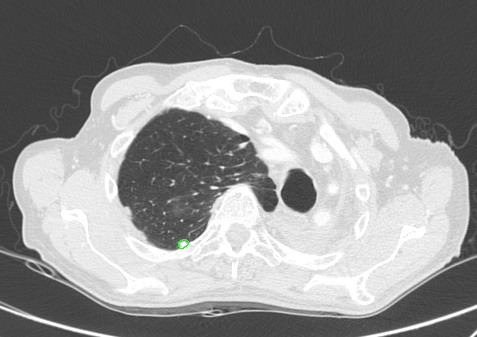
CT of the lungs, contrast-enhanced, transverse slice, lung window.
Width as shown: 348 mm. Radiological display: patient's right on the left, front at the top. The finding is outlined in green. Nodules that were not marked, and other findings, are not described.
- Findings: There is a solid pulmonary nodule in the right lung, posteriorly, against the costal pleura, measuring about 6 mm.
- Impression: 6 mm solid pulmonary nodule in the right lung.